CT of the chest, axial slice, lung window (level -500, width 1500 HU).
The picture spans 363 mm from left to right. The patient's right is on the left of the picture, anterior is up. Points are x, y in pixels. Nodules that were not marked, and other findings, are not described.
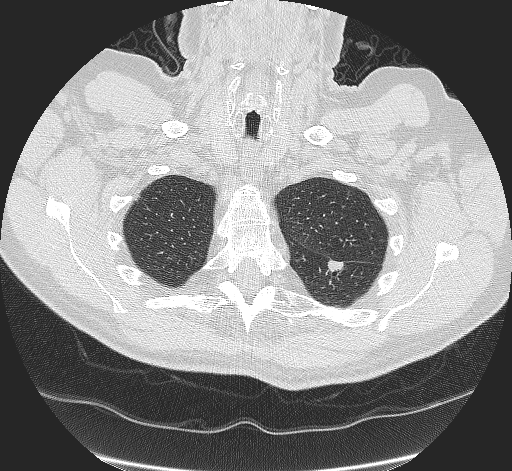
Description: A solid lung nodule is seen in the left lung; it measures about 11 x 9 mm on this slice. Location on the image: (334, 266).